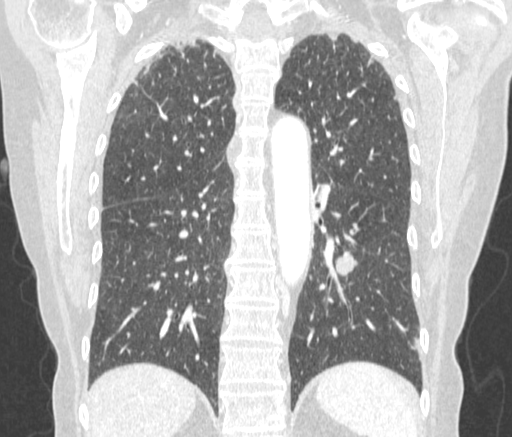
CT of the lungs, coronal reformat, lung window (level -600, width 1600 HU).
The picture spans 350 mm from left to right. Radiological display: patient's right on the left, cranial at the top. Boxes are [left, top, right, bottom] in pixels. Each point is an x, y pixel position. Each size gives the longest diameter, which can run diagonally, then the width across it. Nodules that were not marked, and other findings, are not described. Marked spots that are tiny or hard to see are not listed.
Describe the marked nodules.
At least two nodules are seen on this plane. (1) 16 by 13 mm solid lung nodule in the left lung, within [336, 254, 354, 275]. (2) Lung nodule, 5 by 3 mm, in the mid zone of the left lung, at (358, 222).